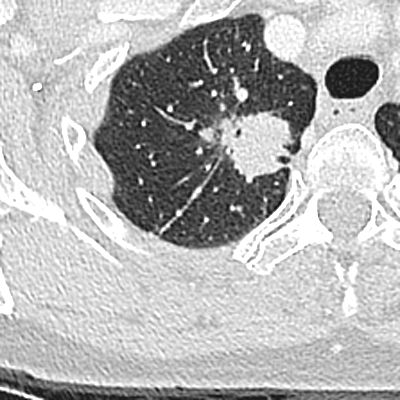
Chest CT, magnified axial slice, lung window settings.
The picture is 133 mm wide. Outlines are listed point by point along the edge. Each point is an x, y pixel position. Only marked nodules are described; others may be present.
On this image: This slice shows a solid nodule of about 24 by 22 mm in the lung. It is dense throughout, with no ground-glass part. Its edge follows 287,122 266,113 251,115 224,135 222,142 228,154 233,151 235,167 246,182 283,167 279,158 289,155 283,146 291,141.
Summary: 24 mm solid nodule in the lung.